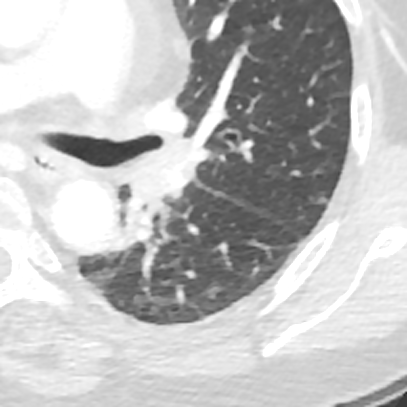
Chest CT, series of seven enlarged axial images, cranial to caudal, lung window (level -600, width 1600 HU).
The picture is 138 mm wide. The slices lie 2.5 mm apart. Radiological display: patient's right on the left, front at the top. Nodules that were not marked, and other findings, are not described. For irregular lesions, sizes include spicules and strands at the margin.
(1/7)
Solid mass in the lung, against the mediastinum or hilum, about 3.0 x 1.8 cm. It is of uniform soft-tissue density and hides the vessels within it.
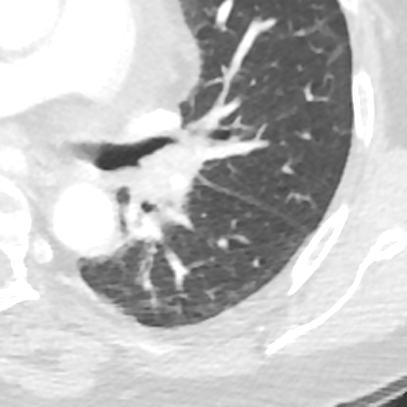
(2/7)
This slice shows a solid mass of about 2.7 x 2.0 cm in the lung, abutting the mediastinal or hilar structures.
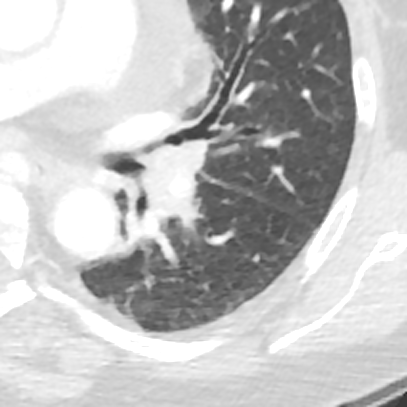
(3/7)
There is an irregularly shaped solid mass in the lung, abutting the mediastinal or hilar structures, measuring about 3.0 x 2.6 cm.
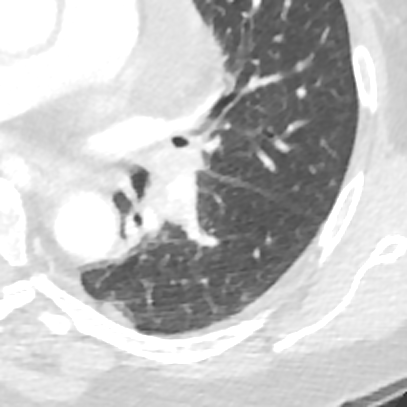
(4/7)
Lobulated or irregular solid mass in the lung, against the mediastinum or hilum, about 3.5 x 2.6 cm.
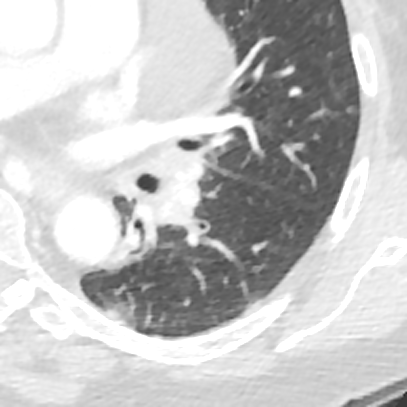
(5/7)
An irregularly shaped solid mass is seen in the lung, against the mediastinum or hilum; it measures about 2.8 x 2.7 cm on this slice.
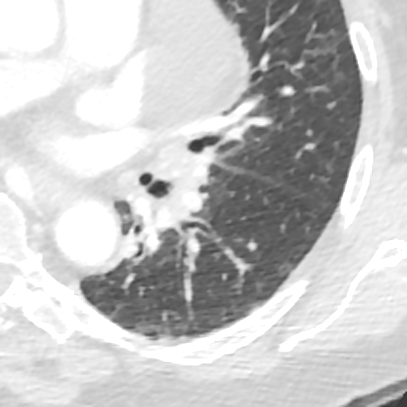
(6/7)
A solid mass is seen in the lung; it measures about 2.9 x 2.2 cm on this slice.
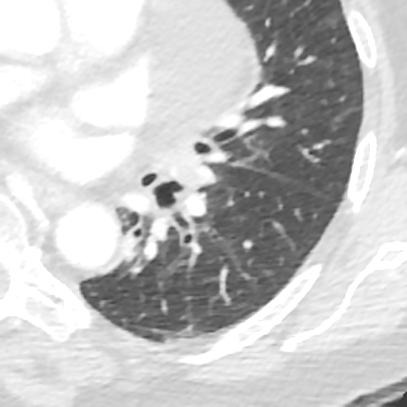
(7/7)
A solid mass is seen in the lung; it measures about 1.8 x 1.5 cm on this slice.
Conclusion: Solid mass in the lung, up to 3.5 cm on these images.